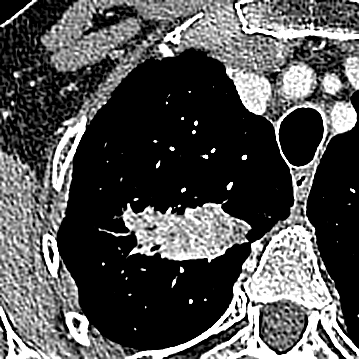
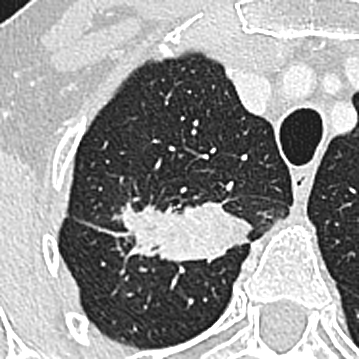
Chest CT, axial slice, magnified, shown in a soft-tissue window and a lung window.
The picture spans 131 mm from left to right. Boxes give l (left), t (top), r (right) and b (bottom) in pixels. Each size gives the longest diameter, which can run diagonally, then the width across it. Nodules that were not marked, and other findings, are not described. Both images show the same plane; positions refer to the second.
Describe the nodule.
This slice shows a solid mass of about 49 x 23 mm in the lung.
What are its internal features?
It is dense throughout, with no ground-glass part.
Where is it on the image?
Location on the image: l=120, t=203, r=254, b=263.
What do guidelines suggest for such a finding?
A lung mass over 3 cm is treated as cancer until proven otherwise and usually needs PET/CT and tissue sampling.